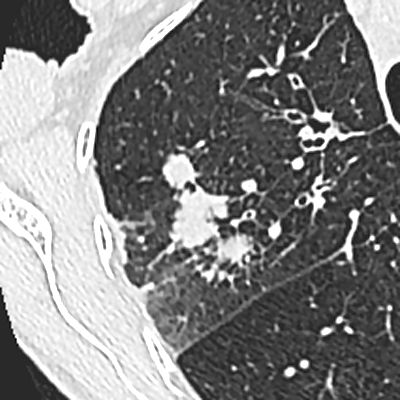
CT of the chest, series of five magnified axial images, cranial to caudal, lung window.
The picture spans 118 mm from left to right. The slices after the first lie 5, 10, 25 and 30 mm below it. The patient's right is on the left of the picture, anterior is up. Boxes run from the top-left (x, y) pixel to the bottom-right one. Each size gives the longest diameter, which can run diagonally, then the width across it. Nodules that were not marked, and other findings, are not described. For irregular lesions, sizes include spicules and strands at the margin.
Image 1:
There is a group of merging nodules or irregular mass in the lung, measuring about 38 by 24 mm. Location on the image: (162, 154) to (253, 264).
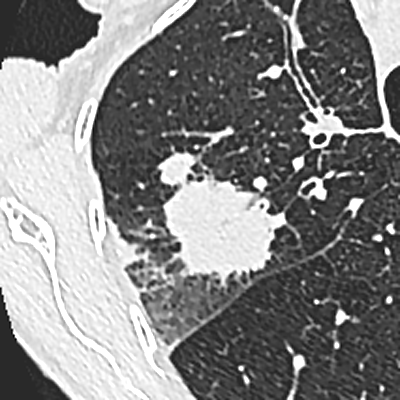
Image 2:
This slice shows a group of merging nodules or irregular mass of about 43 by 36 mm in the lung. It is dense throughout, with no ground-glass part. Its bounding box is (158, 150) to (286, 286).
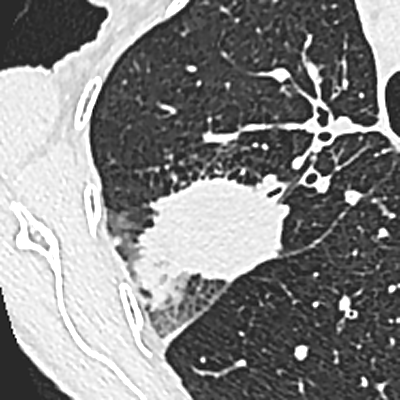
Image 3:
A solid mass is seen in the lung; it measures about 55 by 38 mm on this slice. Location on the image: (133, 175) to (290, 311).
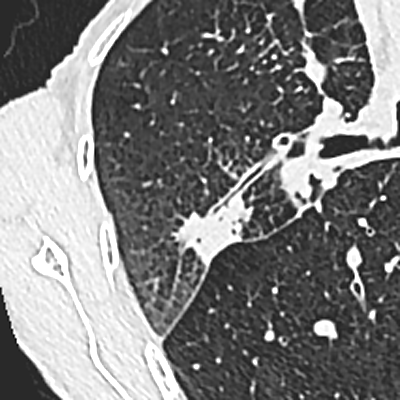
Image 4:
A cluster of touching nodules or irregular nodule is seen in the lung; it measures about 25 by 18 mm on this slice. Position: (175, 190) to (253, 266).
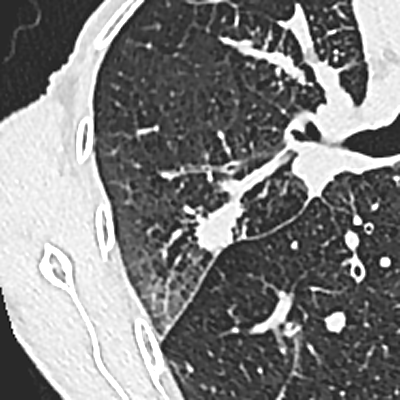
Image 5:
This slice shows a cluster of touching nodules or irregular nodule of about 23 by 13 mm in the lung. Position: (195, 182) to (247, 256).
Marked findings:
Solid mass in the lung, up to 55 mm on these images.